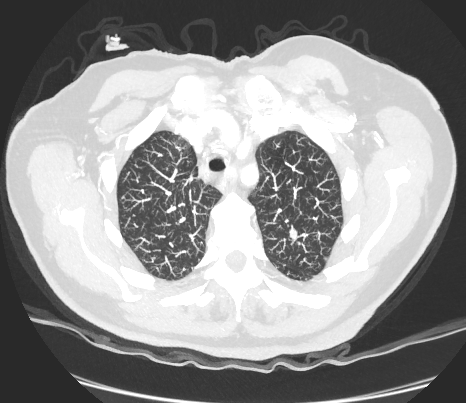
Chest CT, contrast-enhanced, axial MIP over 9 mm, lung window settings.
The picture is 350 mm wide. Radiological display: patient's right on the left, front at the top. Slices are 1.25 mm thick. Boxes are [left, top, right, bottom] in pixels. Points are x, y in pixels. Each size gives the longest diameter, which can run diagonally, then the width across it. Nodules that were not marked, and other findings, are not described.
Description: Two nodules are seen on this projection. (1) Solid nodule, 10 by 6 mm, in the left upper lobe, within [289, 227, 297, 240]. (2) Nodule, 4 mm, in the left upper zone, posterior, at (326, 259).
Conclusion: Multiple pulmonary nodules in the left lung, up to 10 mm here.